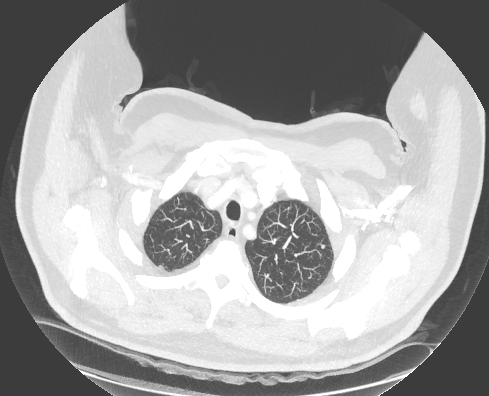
CT of the lungs with intravenous contrast, 10 mm axial MIP, lung window.
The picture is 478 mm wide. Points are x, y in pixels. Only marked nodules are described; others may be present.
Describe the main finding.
This projection shows a nodule of about 6 mm in the left upper lobe.
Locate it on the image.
Location on the image: (323, 247).